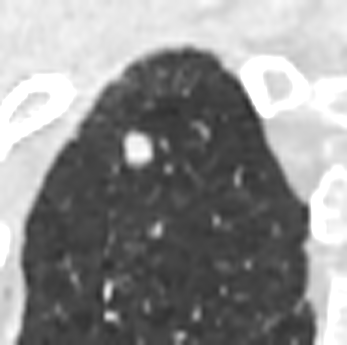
CT of the chest, magnified coronal reformatted image, lung window settings.
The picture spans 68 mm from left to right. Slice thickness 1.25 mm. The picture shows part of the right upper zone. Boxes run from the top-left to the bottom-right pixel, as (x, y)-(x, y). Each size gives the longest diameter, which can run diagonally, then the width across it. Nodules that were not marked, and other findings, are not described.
- Findings: A rounded solid nodule is seen in the right upper lung; it measures about 8 mm on this plane.
- Position: It lies within (123, 134)-(155, 165).